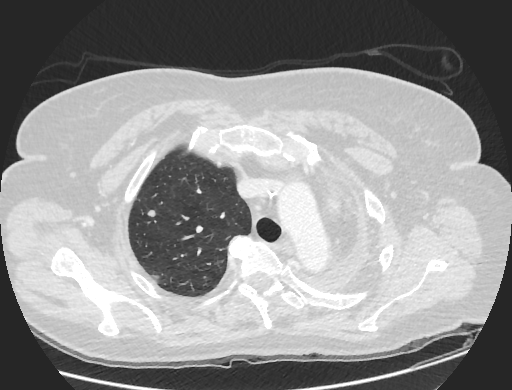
CT of the chest with intravenous contrast, three axial slices from top to bottom, lung window (level -500, width 1500 HU).
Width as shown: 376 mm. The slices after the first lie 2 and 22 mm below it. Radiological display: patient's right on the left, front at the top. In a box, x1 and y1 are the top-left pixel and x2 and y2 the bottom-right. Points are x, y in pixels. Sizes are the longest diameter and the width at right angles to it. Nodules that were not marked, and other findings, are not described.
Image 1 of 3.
There is a solid pulmonary nodule in the right lung, measuring about 6 mm. Position: x1=148 y1=209 x2=155 y2=216.
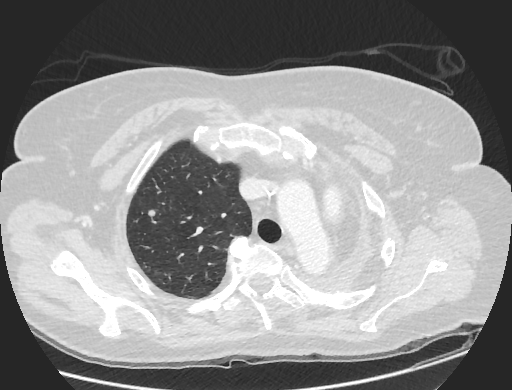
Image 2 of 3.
The pulmonary nodule measures about 4 x 2 mm here. Location on the image: (151, 213).
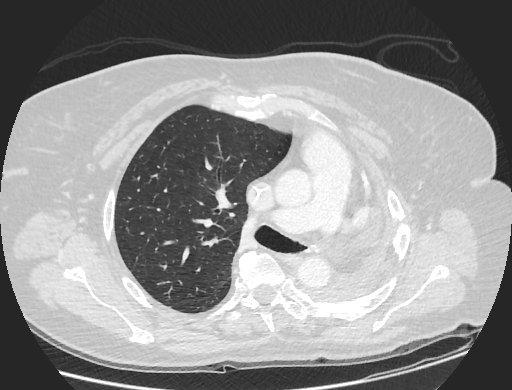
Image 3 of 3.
No nodule is recorded at this level.
Summary: Solid pulmonary nodule in the right lung, up to 6 mm on these images.